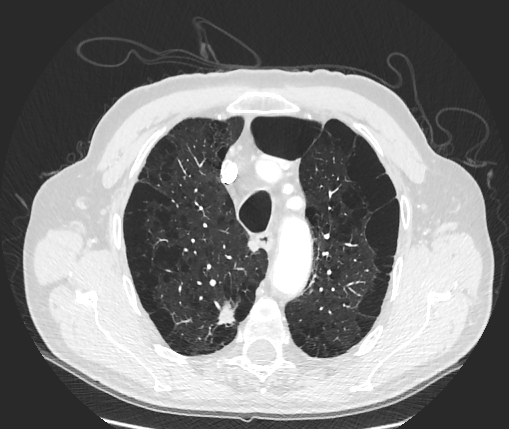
Thoracic CT, series of six axial images, cranial to caudal, lung window settings.
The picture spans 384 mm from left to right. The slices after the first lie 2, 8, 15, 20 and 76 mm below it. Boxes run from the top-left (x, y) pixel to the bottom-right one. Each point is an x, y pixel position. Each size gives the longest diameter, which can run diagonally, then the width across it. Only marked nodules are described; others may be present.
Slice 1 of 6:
This slice shows two pulmonary nodules. (1) 1.7 x 1.2 cm solid nodule in the right upper zone, posterior, within (219, 305) to (234, 325). (2) Solid nodule, 1.0 x 0.8 cm, within (248, 240) to (259, 252).
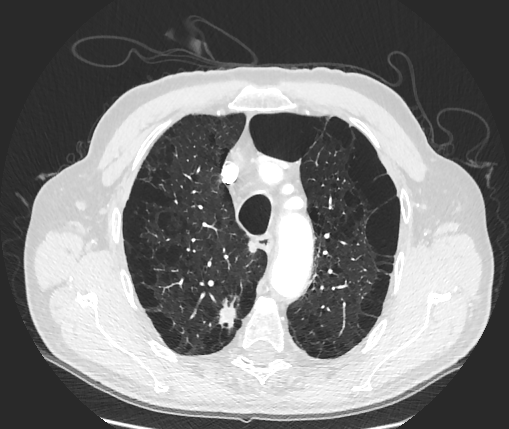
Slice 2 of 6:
There are two pulmonary nodules on this slice. (1) 2.3 x 1.5 cm solid nodule in the upper zone of the right lung, posterior, within (219, 298) to (236, 327). (2) 0.9 x 0.6 cm solid nodule, within (249, 241) to (256, 252).
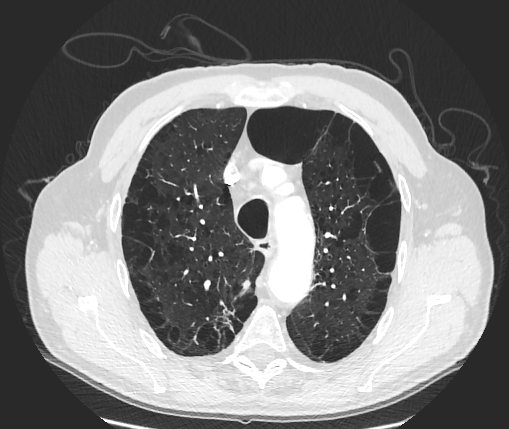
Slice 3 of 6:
There is a nodule in the lung, measuring about 0.8 x 0.7 cm. Its bounding box is (242, 280) to (250, 290).
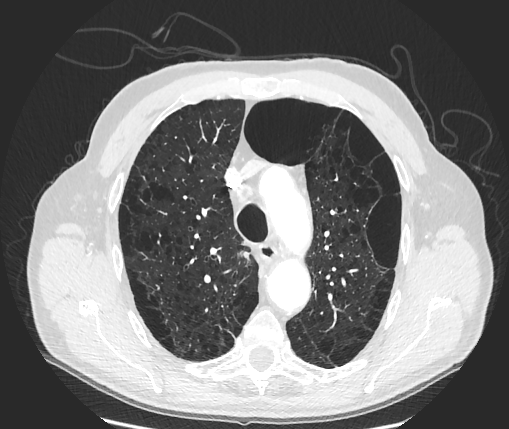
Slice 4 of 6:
A solid nodule is seen in the right upper zone; it measures about 0.9 x 0.6 cm on this slice. It is larger on the slices below. Location on the image: (241, 251) to (249, 260).
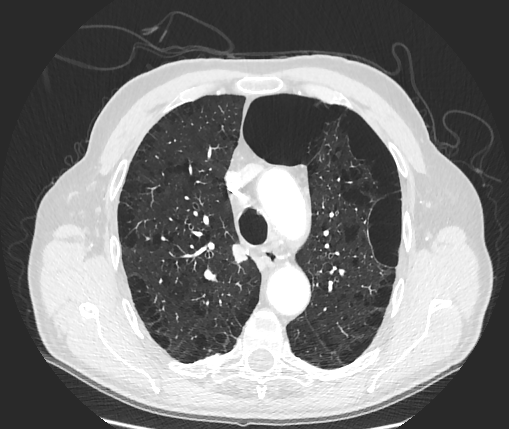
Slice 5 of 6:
There is a solid nodule in the right upper lung, abutting the mediastinal or hilar structures, measuring about 1.6 x 1.1 cm. It is dense throughout, with no ground-glass part. Position: (233, 245) to (247, 263).
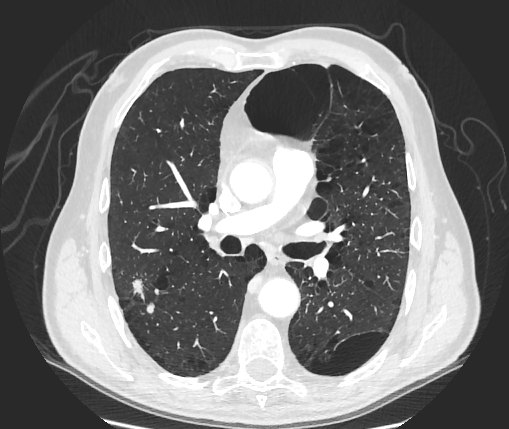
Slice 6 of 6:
This slice shows three pulmonary nodules. (1) 1.3 x 0.8 cm solid nodule in the right mid zone, within (132, 279) to (143, 295). (2) Solid nodule, 0.8 x 0.6 cm, in the right mid zone, within (147, 304) to (154, 314). (3) 0.4 x 0.4 cm nodule in the mid zone of the right lung, posterior, away from the chest wall, at (157, 292).
Summary: These slices show multiple nodules.